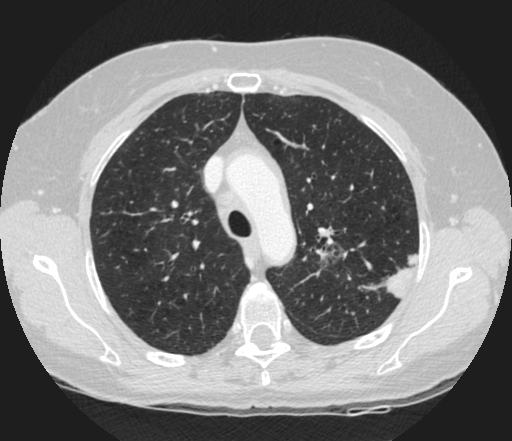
Chest CT, whole-chest slice followed by magnified views.
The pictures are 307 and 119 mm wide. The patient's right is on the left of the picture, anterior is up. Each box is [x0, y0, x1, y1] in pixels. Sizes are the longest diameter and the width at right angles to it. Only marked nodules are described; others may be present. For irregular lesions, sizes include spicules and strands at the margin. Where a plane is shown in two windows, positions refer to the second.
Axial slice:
This slice shows an irregular nodule or cluster of touching nodules of about 29 by 14 mm in the left upper zone, posterior, against the costal pleura. Location on the image: [386, 255, 418, 298].
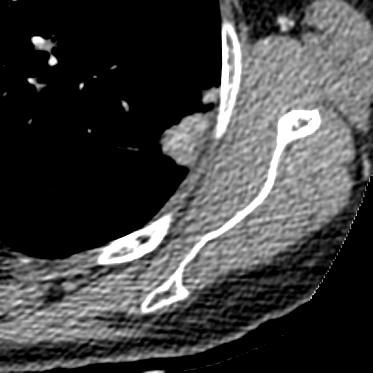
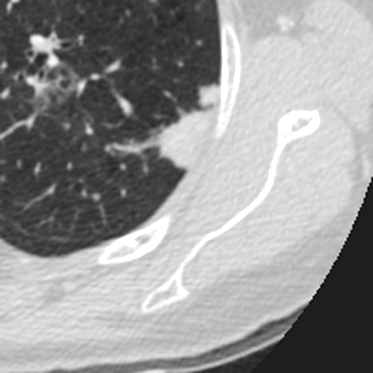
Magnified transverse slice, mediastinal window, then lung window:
There is an irregular nodule or cluster of touching nodules in the lung, abutting the pleura, measuring about 29 by 14 mm. On the soft-tissue window it remains visible, about 80 HU. Location on the image: [158, 87, 219, 169].
Impression: Solid nodule in the upper zone of the left lung, up to 29 mm on these images.